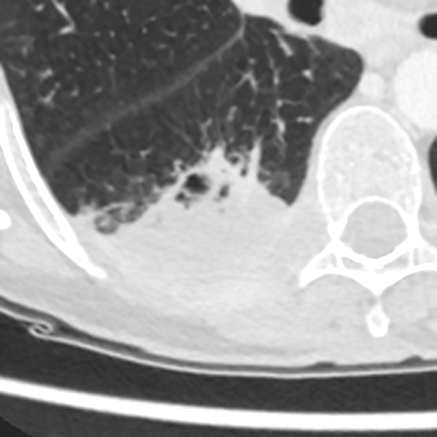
Chest CT, magnified axial slice, lung window settings.
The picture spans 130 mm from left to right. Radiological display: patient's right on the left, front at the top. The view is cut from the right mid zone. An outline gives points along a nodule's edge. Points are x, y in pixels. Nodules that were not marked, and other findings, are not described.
There is a mass in the right mid zone, measuring about 66 x 45 mm. Its edge follows 292,208 254,171 244,171 242,159 229,159 217,144 136,216 105,230 107,208 85,207 72,215 72,223 89,250 142,289 208,294 249,271.